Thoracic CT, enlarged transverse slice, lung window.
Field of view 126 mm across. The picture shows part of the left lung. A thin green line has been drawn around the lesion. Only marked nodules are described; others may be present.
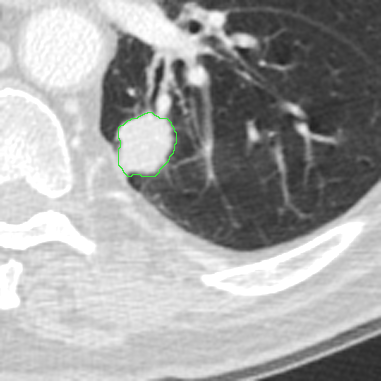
On this image: A solid lung nodule is seen in the left lung; it measures about 22 by 19 mm on this slice.
Impression: 22 mm solid lung nodule in the left lung.